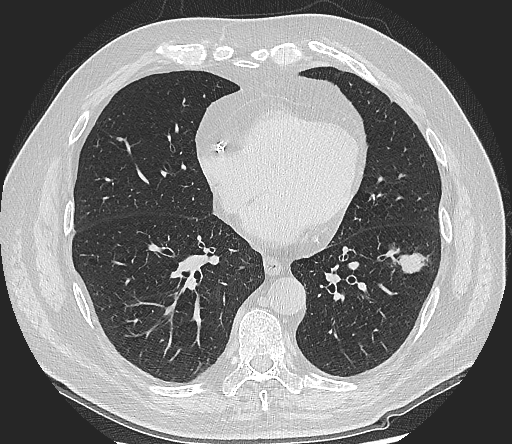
CT of the chest, transverse slice, lung window.
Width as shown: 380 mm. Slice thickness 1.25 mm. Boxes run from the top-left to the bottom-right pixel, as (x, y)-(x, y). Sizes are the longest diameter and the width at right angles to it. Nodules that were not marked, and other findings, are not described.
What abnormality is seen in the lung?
A solid mass is seen in the left lung; it measures about 20 x 17 mm on this slice. This slice passes near its lower edge.
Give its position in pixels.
Its bounding box is (399, 253)-(425, 273).